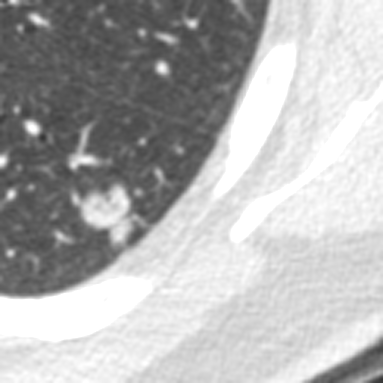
CT of the lungs, transverse slice, magnified, lung window.
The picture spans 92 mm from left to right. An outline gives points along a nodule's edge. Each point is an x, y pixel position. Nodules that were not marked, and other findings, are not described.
On this image: Solid nodule in the lung, against the costal pleura, about 1.6 x 1.3 cm. It is dense throughout, with no ground-glass part. Its outline runs through 92,192 82,211 86,225 96,232 107,232 112,248 122,249 137,228 125,189.